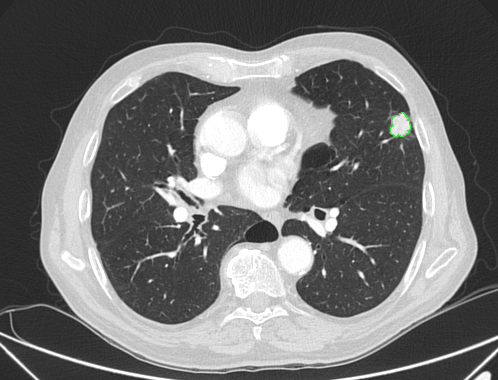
CT of the chest with intravenous contrast, transverse slice, lung window settings.
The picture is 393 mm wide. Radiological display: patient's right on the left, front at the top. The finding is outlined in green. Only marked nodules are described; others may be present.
{"findings": "Solid nodule in the left mid lung, anterior, about 1.9 x 1.5 cm."}